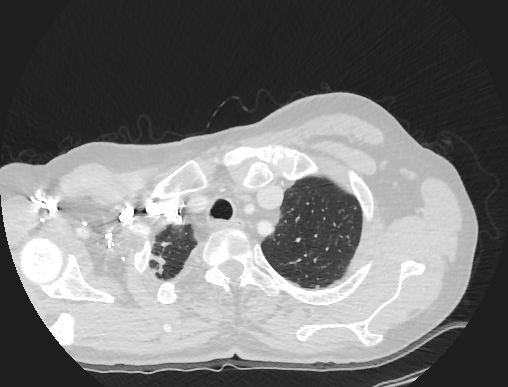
CT of the lungs with intravenous contrast, series of five axial images, cranial to caudal, lung window (level -450, width 1500 HU).
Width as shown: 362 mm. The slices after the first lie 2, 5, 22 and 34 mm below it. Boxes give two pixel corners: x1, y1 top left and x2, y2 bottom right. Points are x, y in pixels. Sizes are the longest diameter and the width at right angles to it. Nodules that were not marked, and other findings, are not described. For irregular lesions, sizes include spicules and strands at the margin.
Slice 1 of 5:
At least two nodules are seen on this slice. (1) Irregular nodule or cluster of touching nodules, 1.7 x 1.2 cm, in the right apical zone, in contact with the chest wall pleura, within x1=150 y1=254 x2=165 y2=275. (2) Nodule, 0.7 x 0.4 cm, in the right apical lung, close to the pleura, within x1=161 y1=242 x2=171 y2=247.
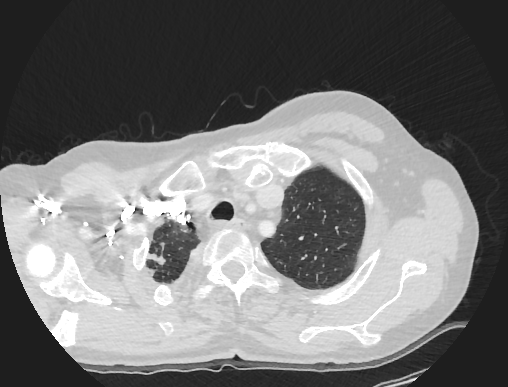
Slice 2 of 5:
Three nodules are seen on this slice. (1) 0.7 x 0.5 cm nodule in the right apical zone, abutting the pleura, within x1=147 y1=267 x2=155 y2=276. (2) 1.4 x 0.8 cm nodule in the right apical lung, in contact with the chest wall pleura, within x1=147 y1=254 x2=166 y2=265. (3) Nodule, 0.3 x 0.3 cm, in the apical zone of the right lung, at (161, 244).
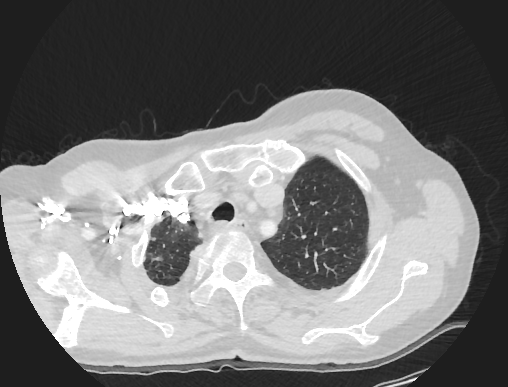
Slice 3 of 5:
This slice shows two pulmonary nodules. (1) Nodule, 0.4 x 0.3 cm, in the apical zone of the right lung, in contact with the chest wall pleura, at (153, 239). (2) 0.5 x 0.4 cm nodule in the right apical lung, within x1=157 y1=256 x2=163 y2=261.
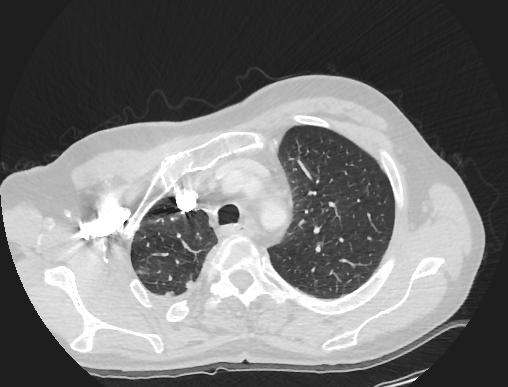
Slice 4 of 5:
There are two pulmonary nodules on this slice. (1) Nodule, 0.5 x 0.3 cm, in the right apical lung, posteriorly, in contact with the chest wall pleura, within x1=164 y1=293 x2=171 y2=296. (2) Nodule, 0.8 x 0.6 cm, in the right apical zone, posteriorly, within x1=186 y1=281 x2=195 y2=290.
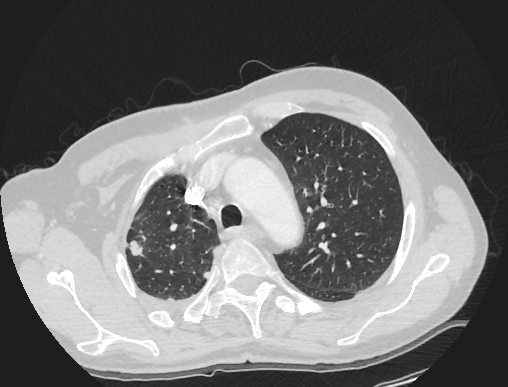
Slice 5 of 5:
This slice shows two pulmonary nodules. (1) Solid nodule, 1.3 x 0.9 cm, in the right upper lung, within x1=129 y1=239 x2=142 y2=256. (2) Nodule, 0.6 x 0.5 cm, in the right upper lung, posterior, abutting the mediastinal or hilar structures, within x1=203 y1=271 x2=210 y2=279.
IMPRESSION: Multiple pulmonary nodules in the right lung.